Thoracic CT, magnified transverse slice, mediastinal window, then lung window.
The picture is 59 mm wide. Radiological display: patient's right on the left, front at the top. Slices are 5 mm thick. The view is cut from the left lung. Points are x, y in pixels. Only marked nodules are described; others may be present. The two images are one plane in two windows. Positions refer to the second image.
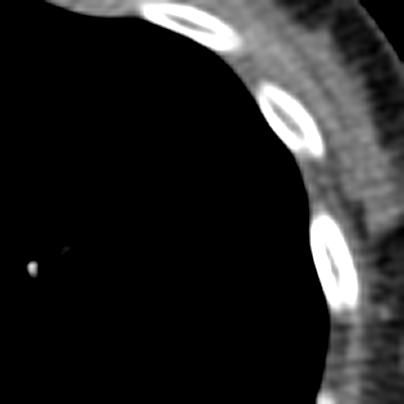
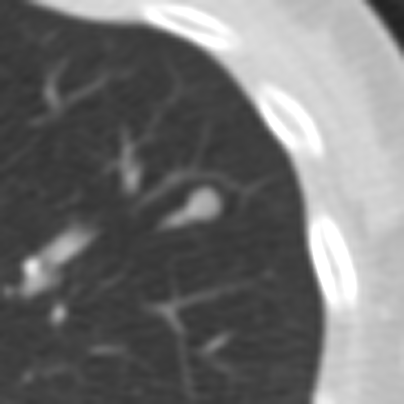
There is a nodule in the left lung, measuring about 6 mm. Position: (206, 204).